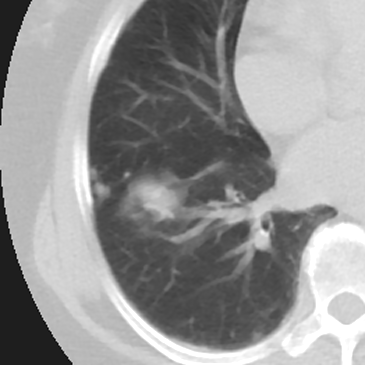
Thoracic CT, targeted axial image, lung window.
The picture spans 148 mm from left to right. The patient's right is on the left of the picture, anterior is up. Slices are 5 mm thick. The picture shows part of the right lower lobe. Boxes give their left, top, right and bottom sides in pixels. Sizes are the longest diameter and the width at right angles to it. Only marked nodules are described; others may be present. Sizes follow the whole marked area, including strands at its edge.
{"findings": "There is a solid lung mass in the right lower lobe, measuring about 21 x 15 mm.", "position": "It lies within left=134, top=184, right=177, bottom=222."}